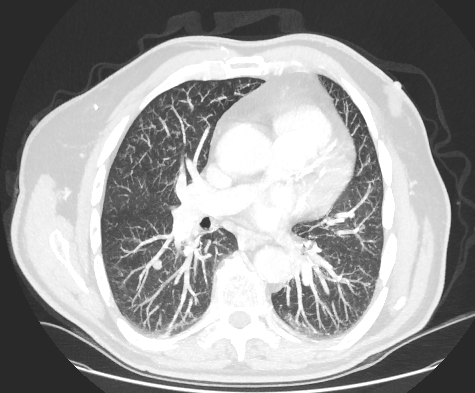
CT of the lungs, axial maximum intensity projection, 10 mm slab, lung window settings.
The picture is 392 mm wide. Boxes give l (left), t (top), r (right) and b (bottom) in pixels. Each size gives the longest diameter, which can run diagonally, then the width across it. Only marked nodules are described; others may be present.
Findings: This projection shows a rounded solid nodule of about 8 mm in the right lung, posterior. It lies within l=153, t=261, r=161, b=269.
Summary: Solid nodule in the right lung, mean diameter 7 mm.